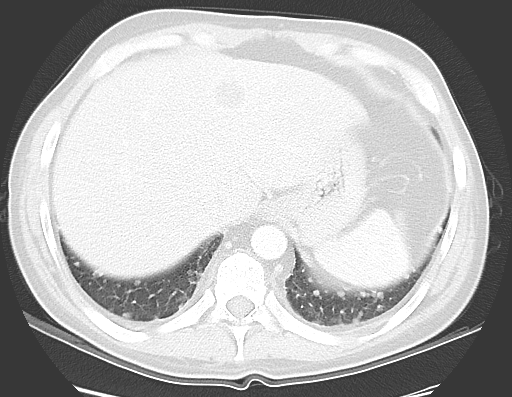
CT of the chest with intravenous contrast, an overview slice, then enlarged views.
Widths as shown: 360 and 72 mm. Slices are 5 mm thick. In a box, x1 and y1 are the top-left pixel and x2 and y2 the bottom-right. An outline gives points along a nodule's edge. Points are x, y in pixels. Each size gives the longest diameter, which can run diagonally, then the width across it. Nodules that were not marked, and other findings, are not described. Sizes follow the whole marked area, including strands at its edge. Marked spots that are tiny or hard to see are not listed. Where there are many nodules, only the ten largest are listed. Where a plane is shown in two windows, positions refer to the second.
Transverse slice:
Numerous pulmonary nodules are seen on this slice. (1) 6 mm nodule in the right basal lung, within x1=93 y1=271 x2=102 y2=278. (2) 6 x 4 mm nodule in the right basal zone, posteriorly, within x1=123 y1=313 x2=131 y2=318. (3) 6 x 4 mm nodule in the basal zone of the right lung, within x1=134 y1=279 x2=141 y2=285. (4) Nodule, 11 x 7 mm, in the right basal lung, within x1=186 y1=270 x2=195 y2=284. (5) Nodule, 8 x 5 mm, in the left basal lung, within x1=314 y1=289 x2=321 y2=299. (6) 7 x 5 mm nodule in the left basal lung, within x1=337 y1=291 x2=345 y2=299. (7) Cluster of touching nodules or irregular nodule, 11 x 6 mm, in the left basal zone, abutting the pleura, within x1=351 y1=310 x2=363 y2=322. (8) Irregular nodule or cluster of touching nodules, 21 x 9 mm, in the left basal lung, within x1=354 y1=291 x2=383 y2=303. (9) 6 mm nodule in the basal zone of the left lung, within x1=376 y1=304 x2=382 y2=312. (10) 5 mm nodule in the left basal lung, at (440, 230).
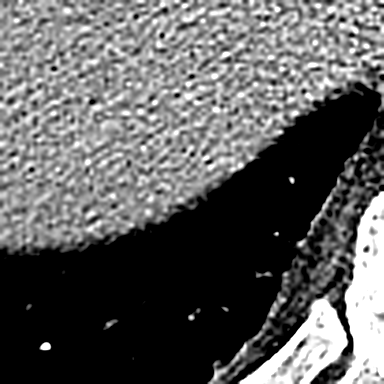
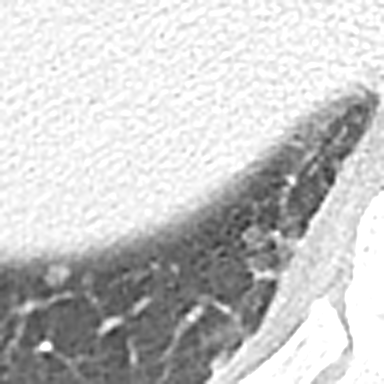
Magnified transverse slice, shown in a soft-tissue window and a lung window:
At least two nodules are seen on this slice. (1) Nodule, 6 x 4 mm, in the right lung, outline 64,261 49,266 46,282 61,286 73,274. (2) Nodule, 11 x 7 mm, in the basal zone of the right lung, outline 247,228 240,243 251,282 273,282 275,252 265,247 267,229.
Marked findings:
Multiple pulmonary nodules in both lungs.